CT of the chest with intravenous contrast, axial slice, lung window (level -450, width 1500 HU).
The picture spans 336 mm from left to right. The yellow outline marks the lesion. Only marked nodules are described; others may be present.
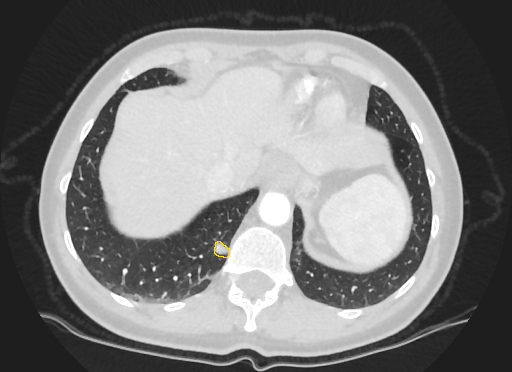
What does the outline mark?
A solid nodule is seen in the right lower lobe, posterior; it measures about 1.1 x 0.8 cm on this slice.